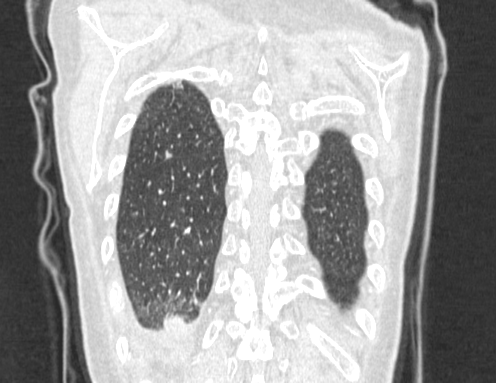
Chest CT with intravenous contrast, coronal reformatted image, lung window (level -550, width 1400 HU).
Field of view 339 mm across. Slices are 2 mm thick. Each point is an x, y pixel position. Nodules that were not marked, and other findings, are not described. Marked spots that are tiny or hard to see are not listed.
Lung nodule in the mid zone of the right lung, about 0.4 x 0.4 cm. Position: (167, 155).